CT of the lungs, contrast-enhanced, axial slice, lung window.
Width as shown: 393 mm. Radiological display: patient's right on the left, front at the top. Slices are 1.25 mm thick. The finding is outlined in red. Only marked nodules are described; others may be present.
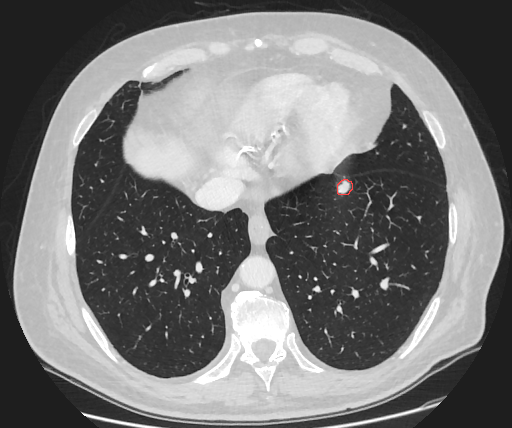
- Findings: There is a solid nodule in the left lower lung, measuring about 12 by 10 mm.